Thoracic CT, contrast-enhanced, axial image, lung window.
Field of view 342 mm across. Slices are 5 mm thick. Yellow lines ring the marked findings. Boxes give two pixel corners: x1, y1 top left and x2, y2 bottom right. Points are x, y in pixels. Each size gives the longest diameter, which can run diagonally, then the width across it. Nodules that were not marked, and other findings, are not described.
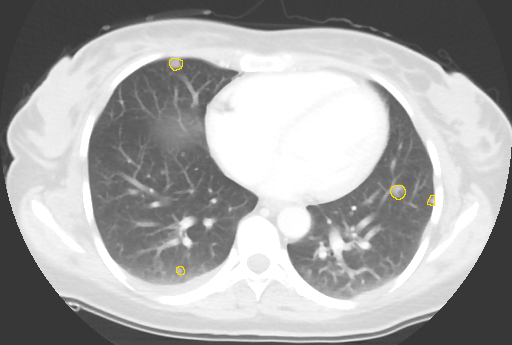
- Findings: Four nodules are seen on this slice. (1) Nodule, 0.8 x 0.7 cm, in the right basal zone, anterior, against the costal pleura, within x1=170 y1=59 x2=181 y2=69. (2) 0.5 x 0.4 cm nodule in the basal zone of the right lung, posterior, within x1=177 y1=267 x2=183 y2=273. (3) 0.9 x 0.9 cm solid nodule in the left lower lung, away from the chest wall, within x1=391 y1=186 x2=404 y2=198. (4) 0.6 x 0.4 cm nodule in the basal zone of the left lung, abutting the pleura, at (431, 201).
- Impression: Four pulmonary nodules in both lungs, the largest 0.9 cm on this slice.